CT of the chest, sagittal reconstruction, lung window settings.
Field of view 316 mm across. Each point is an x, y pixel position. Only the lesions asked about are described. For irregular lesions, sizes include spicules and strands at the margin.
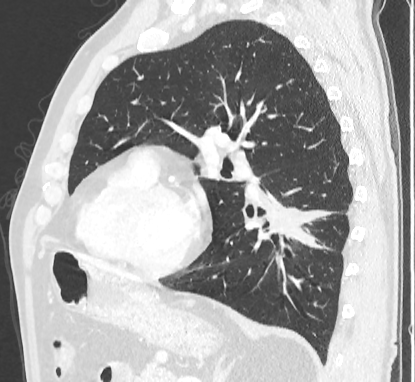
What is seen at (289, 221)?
Irregular solid mass in the lower lobe, posterior, about 46 x 33 mm. It is dense throughout, with no ground-glass part.